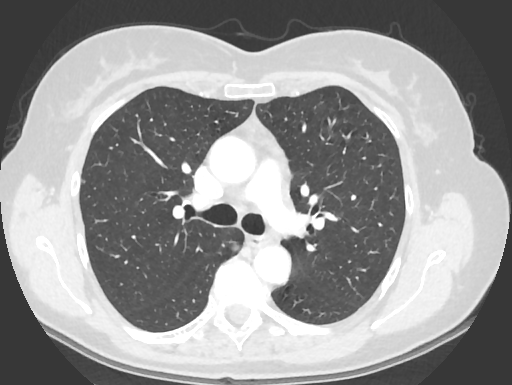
Chest CT, contrast-enhanced, transverse slice, lung window.
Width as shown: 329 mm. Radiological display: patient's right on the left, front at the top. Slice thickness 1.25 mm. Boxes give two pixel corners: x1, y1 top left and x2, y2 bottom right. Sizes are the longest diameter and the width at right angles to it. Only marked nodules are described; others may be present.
Solid lesion in the lung, about 6 mm. This slice passes near its lower edge. It lies within x1=232 y1=244 x2=240 y2=252.